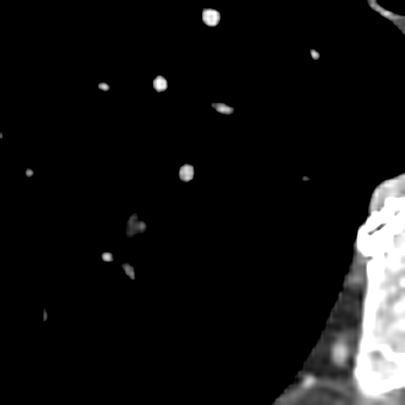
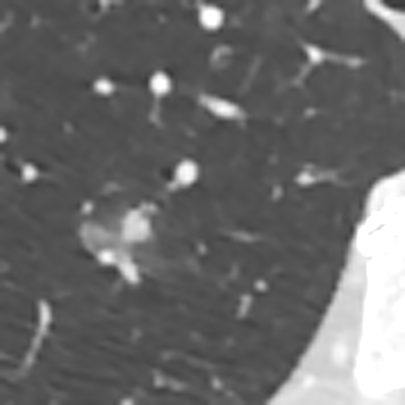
CT of the chest, enlarged axial slice, shown in a soft-tissue window and a lung window.
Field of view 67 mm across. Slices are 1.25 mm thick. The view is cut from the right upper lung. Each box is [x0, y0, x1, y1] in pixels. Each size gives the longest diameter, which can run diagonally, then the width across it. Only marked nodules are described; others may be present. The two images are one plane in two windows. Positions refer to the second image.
Description: This slice shows an irregular part-solid nodule of about 14 by 8 mm in the right upper zone, surrounded by aerated lung. It has both a ground-glass part and a denser solid part. Position: [78, 205, 158, 258].
Conclusion: 14 mm part-solid nodule in the upper zone of the right lung.